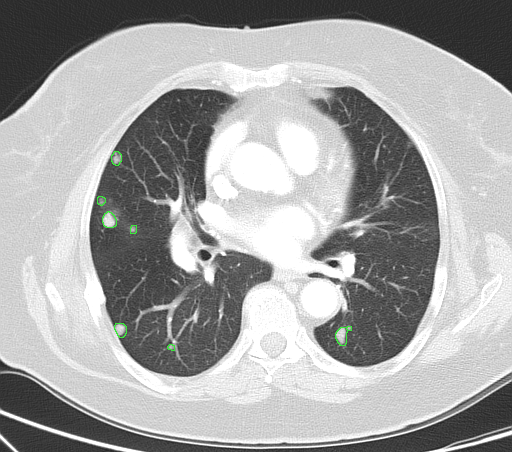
Thoracic CT, contrast-enhanced, axial slice through the mid lungs, lung window settings.
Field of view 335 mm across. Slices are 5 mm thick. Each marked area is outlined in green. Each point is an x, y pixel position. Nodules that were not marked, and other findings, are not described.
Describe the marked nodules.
Eight nodules are seen on this slice. (1) 5 mm nodule in the mid zone of the right lung, close to the pleura, at (101, 200). (2) Nodule, 10 x 8 mm, in the right mid lung, close to the pleura, at (109, 220). (3) Nodule, 8 x 6 mm, in the right mid lung, anterior, against the costal pleura, at (116, 158). (4) Nodule, 9 x 6 mm, in the mid zone of the right lung, posteriorly, in contact with the chest wall pleura, at (120, 328). (5) 5 mm nodule in the mid zone of the right lung, away from the chest wall, at (133, 229). (6) 4 mm nodule in the right mid zone, posterior, at (170, 347). (7) 11 x 7 mm nodule in the left mid zone, posterior, at (341, 335). (8) Nodule, 2 mm, in the left mid zone, posteriorly, away from the chest wall, at (349, 328).